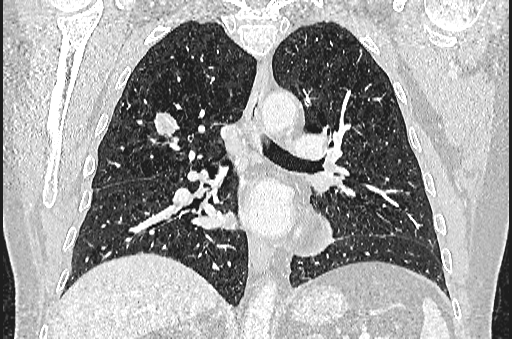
Thoracic CT, contrast-enhanced, coronal reconstruction, lung window (level -450, width 1500 HU).
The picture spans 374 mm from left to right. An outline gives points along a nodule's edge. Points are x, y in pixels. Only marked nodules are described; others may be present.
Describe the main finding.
There is a solid nodule in the right upper lobe, measuring about 19 by 16 mm.
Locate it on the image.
Its outline runs through 157,113 155,118 155,124 158,133 172,134 178,127 174,118 170,115 170,113.